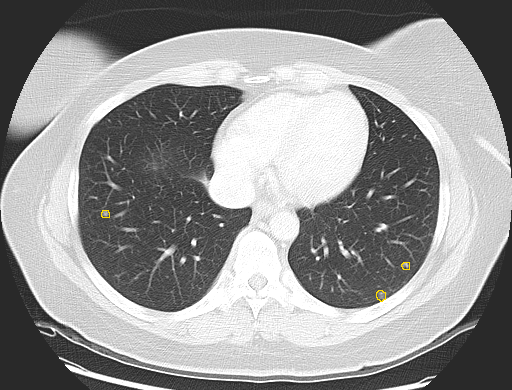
Thoracic CT with intravenous contrast, axial image, lung window.
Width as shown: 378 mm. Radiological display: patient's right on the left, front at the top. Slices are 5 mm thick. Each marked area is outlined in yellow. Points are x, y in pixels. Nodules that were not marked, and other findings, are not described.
Description: There are three pulmonary nodules on this slice. (1) Nodule, 0.5 x 0.5 cm, in the right lower lung, surrounded by aerated lung, at (105, 213). (2) Nodule, 0.7 x 0.6 cm, in the lower zone of the left lung, posterior, in contact with the chest wall pleura, at (380, 294). (3) 0.5 x 0.5 cm nodule in the left lower zone, posteriorly, subpleural, at (406, 265).
Conclusion: Three pulmonary nodules in both lungs, the largest 0.7 cm on this slice.